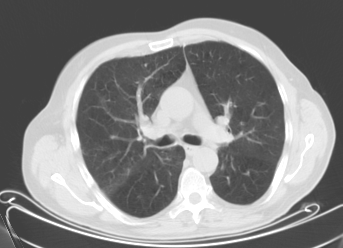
Thoracic CT, whole-chest slice followed by magnified views.
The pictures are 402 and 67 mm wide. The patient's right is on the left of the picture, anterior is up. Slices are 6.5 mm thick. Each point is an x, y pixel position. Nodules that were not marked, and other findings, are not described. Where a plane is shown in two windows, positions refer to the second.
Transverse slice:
A nodule is seen in the right lung, anteriorly, subpleural; it measures about 5 mm on this slice. Location on the image: (146, 64).
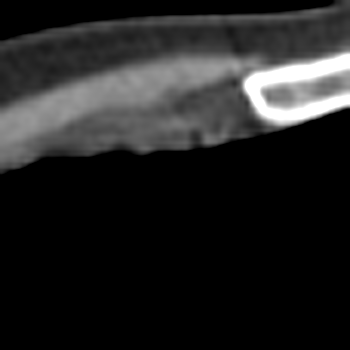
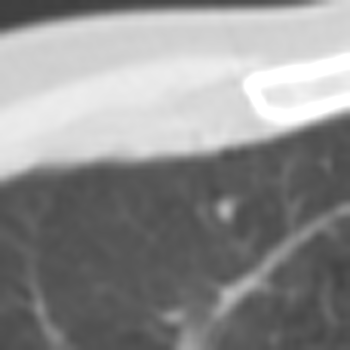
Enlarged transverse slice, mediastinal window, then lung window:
A nodule is seen in the right lung, peripheral; it measures about 5 mm on this slice. It lies about 9 mm from the chest wall pleura. Location on the image: (229, 209).
Impression: Nodule in the right lung, up to 5 mm on these images.